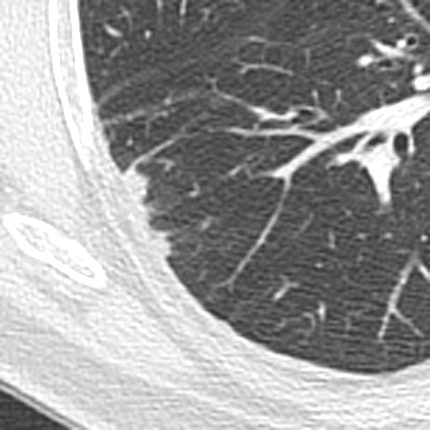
CT of the lungs, series of four magnified axial images, cranial to caudal, lung window (level -600, width 1500 HU).
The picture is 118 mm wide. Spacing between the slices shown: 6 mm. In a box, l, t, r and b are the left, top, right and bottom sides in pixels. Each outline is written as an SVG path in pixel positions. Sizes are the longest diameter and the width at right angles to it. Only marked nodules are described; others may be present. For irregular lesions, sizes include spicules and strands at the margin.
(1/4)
There is a band-like opacity in the lung, measuring about 26 x 7 mm. It is larger on the slices below. Its edge follows M132 171L125 177L129 194L143 214L155 243L167 257L170 254L168 238L154 226L151 210L143 203L151 194V179Z.
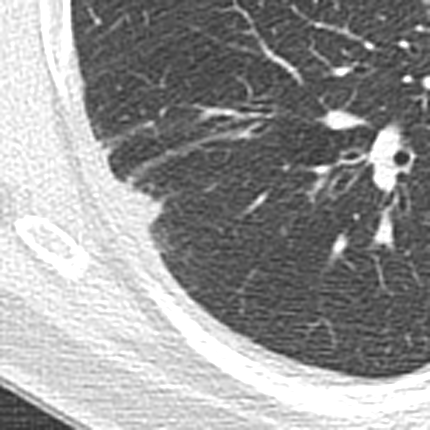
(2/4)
Solid mass in the lung, about 15 x 8 mm. It is larger on the slices below. Its edge follows M131 177L122 185L146 225L151 227L162 214V206L139 188Z.
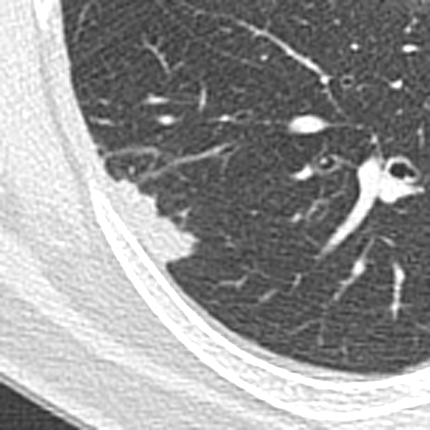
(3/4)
This slice shows a solid mass of about 30 x 13 mm in the lung, in contact with the chest wall pleura. It is of uniform soft-tissue density and hides the vessels within it. Location on the image: l=112, t=177, r=199, b=263.
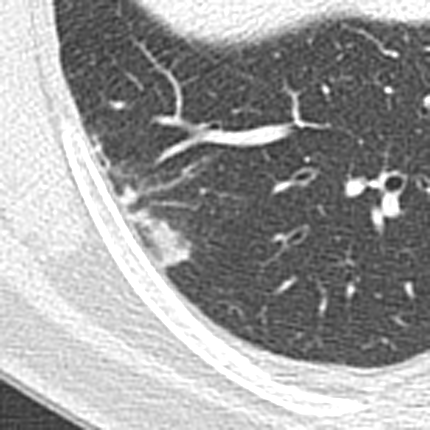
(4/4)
A solid mass is seen in the lung; it measures about 27 x 11 mm on this slice. Its outline runs through M124 186L121 203L129 210L130 218L143 228L146 245L165 269H172L188 262L193 256L190 240L147 208L130 211L138 193L133 186Z.
IMPRESSION: Solid mass in the lung, up to 30 mm on these images.